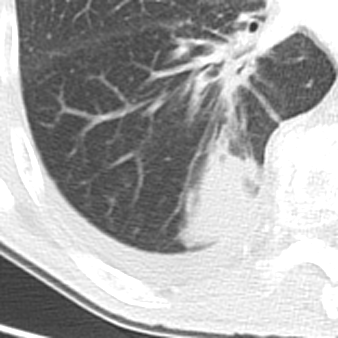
CT of the chest, magnified axial slice, lung window.
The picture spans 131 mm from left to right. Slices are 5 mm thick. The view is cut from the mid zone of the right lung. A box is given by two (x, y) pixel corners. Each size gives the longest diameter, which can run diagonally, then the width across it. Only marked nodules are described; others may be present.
{"findings": "There is a solid lung mass in the right mid lung, measuring about 44 by 23 mm.", "position": "(178, 140)-(259, 246)."}